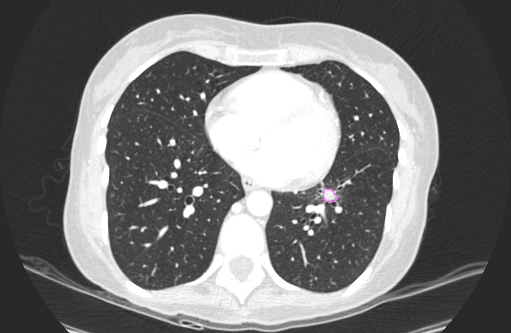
Thoracic CT, contrast-enhanced, axial image, lung window (level -550, width 1400 HU).
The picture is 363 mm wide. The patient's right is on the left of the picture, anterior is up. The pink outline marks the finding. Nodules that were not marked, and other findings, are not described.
A solid lung nodule is seen in the left lower zone; it measures about 1.0 x 0.8 cm on this slice.